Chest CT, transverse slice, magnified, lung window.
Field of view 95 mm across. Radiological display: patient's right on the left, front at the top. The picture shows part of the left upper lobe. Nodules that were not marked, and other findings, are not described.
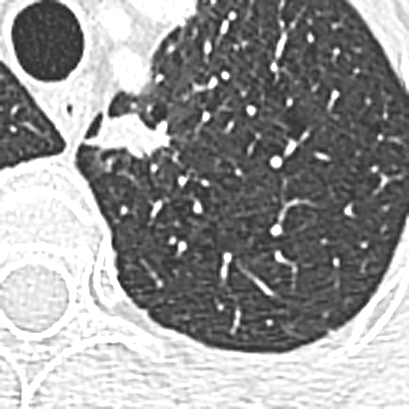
A solid nodule is seen in the left upper lobe; it measures about 1.6 x 1.0 cm on this slice.